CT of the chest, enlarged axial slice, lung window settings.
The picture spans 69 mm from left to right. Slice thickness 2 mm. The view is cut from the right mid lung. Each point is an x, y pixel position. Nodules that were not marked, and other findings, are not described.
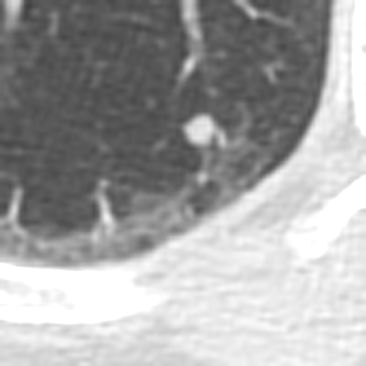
- Findings: There is a solid pulmonary nodule in the right mid zone, away from the chest wall, measuring about 6 mm.
- Appearance: It is dense throughout, with no ground-glass part.
- Position: (202, 132).